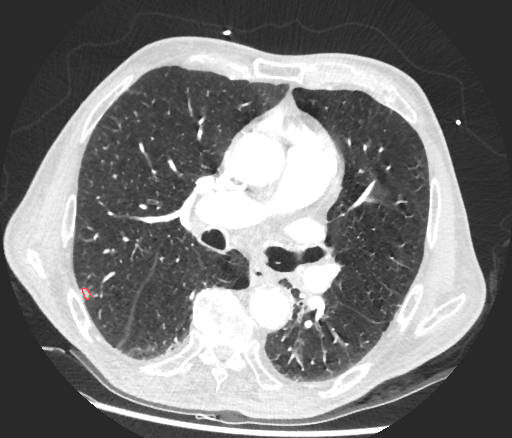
CT of the lungs, contrast-enhanced, axial image, lung window settings.
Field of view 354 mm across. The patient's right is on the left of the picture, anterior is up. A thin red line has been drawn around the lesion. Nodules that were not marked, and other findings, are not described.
- Findings: A solid lung nodule is seen in the right lung, posteriorly; it measures about 7 by 3 mm on this slice.